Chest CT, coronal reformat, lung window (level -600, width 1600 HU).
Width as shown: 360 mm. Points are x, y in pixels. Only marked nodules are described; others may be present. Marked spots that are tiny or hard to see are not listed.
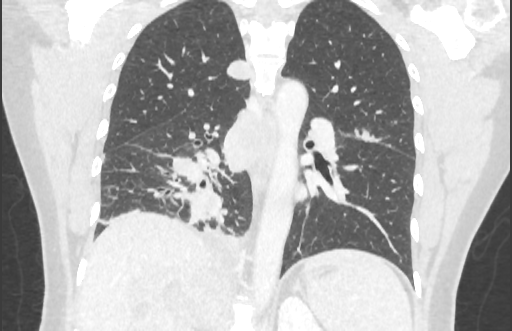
- Findings: Solid nodule in the right lung, about 18 by 15 mm.
- Appearance: It is of uniform soft-tissue density and hides the vessels within it.
- Position: (240, 70).
- Impression: Solid nodule in the right lung, 18 mm.